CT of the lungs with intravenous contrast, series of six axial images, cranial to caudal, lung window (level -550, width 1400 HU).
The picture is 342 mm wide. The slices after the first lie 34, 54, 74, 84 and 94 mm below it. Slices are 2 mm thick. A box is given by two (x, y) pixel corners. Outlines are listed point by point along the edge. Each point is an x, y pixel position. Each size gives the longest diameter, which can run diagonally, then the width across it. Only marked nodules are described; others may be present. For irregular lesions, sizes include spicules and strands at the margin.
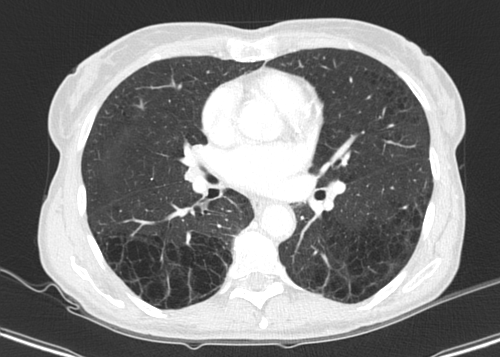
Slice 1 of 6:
No marked nodule on this slice.
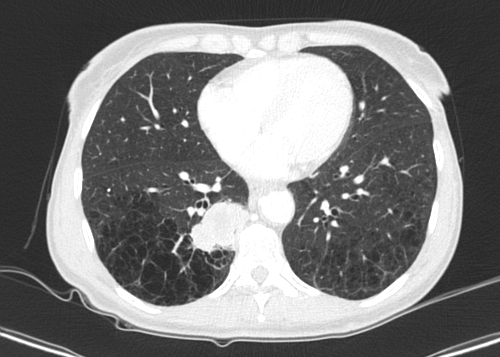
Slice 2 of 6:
A solid mass is seen in the lower zone of the right lung, posterior; it measures about 45 by 31 mm on this slice. Its bounding box is (190, 203)-(248, 251).
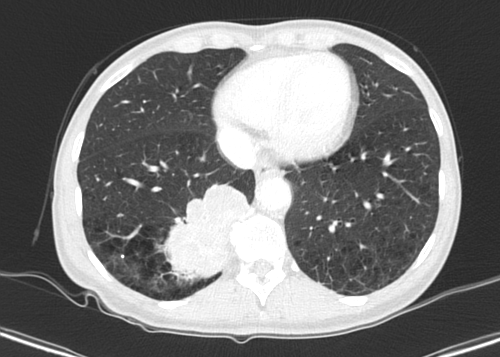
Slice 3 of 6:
It measures about 67 by 51 mm on this slice. It is dense throughout, with no ground-glass part. It lies within (168, 186)-(254, 275).
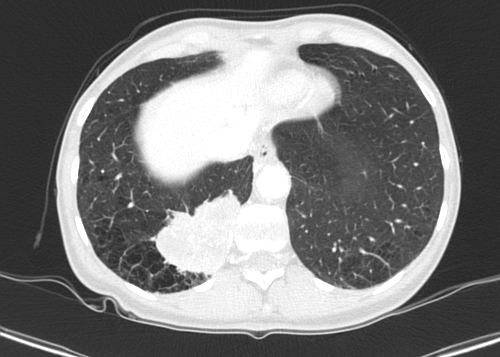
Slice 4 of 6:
About 66 by 51 mm here. Location on the image: (154, 193)-(240, 275).
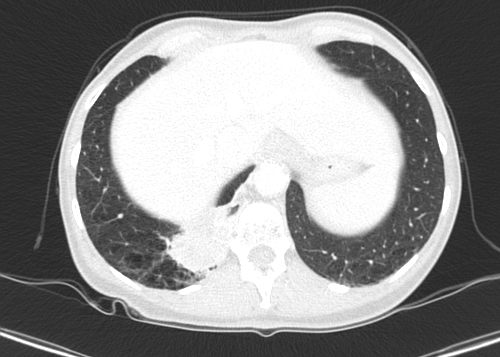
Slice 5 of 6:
The mass measures about 71 by 41 mm here. It lies within (165, 185)-(245, 275).
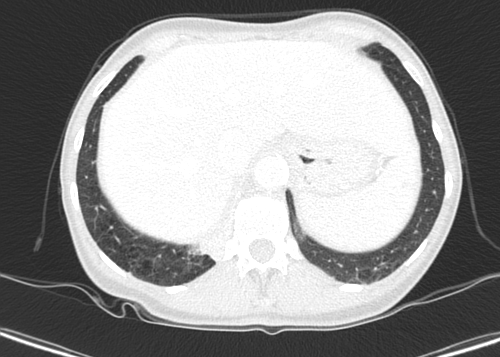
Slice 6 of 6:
About 53 by 21 mm here. Its edge follows (241, 191) (239, 191) (230, 205) (224, 222) (220, 228) (213, 235) (196, 244) (193, 248) (195, 253) (208, 254) (217, 262) (221, 261) (226, 241) (233, 233) (234, 213).
Summary: Solid mass in the right lower lung, up to 71 mm on these images. A lung mass over 3 cm is treated as cancer until proven otherwise and usually needs PET/CT and tissue sampling.